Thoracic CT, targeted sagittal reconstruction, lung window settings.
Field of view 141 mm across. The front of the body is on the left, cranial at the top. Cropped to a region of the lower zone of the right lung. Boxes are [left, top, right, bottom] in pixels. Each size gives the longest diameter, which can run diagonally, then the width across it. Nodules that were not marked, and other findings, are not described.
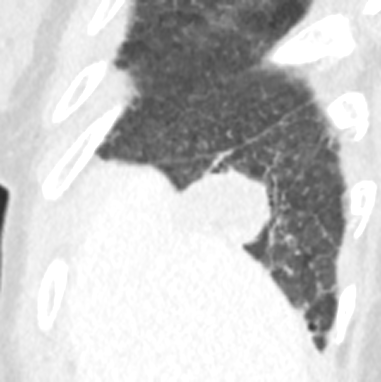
- Findings: There is an oval solid lesion in the right lower zone, measuring about 3.7 x 2.7 cm.
- Appearance: It is dense throughout, with no ground-glass part.
- Position: Its bounding box is [172, 173, 271, 243].